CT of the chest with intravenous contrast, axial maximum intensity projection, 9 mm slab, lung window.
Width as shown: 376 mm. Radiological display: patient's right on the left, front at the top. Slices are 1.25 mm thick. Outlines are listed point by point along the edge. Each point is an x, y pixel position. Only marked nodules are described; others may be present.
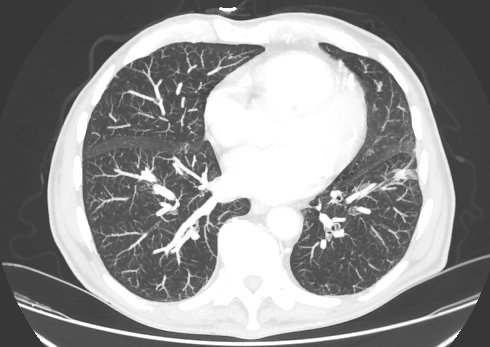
{"findings": "There is a solid nodule in the left lower zone, measuring about 1.2 x 1.1 cm.", "position": "(404, 168) (396, 171) (393, 177) (395, 180) (406, 180) (407, 179).", "impression": "Solid nodule in the left lower zone, 1.2 cm."}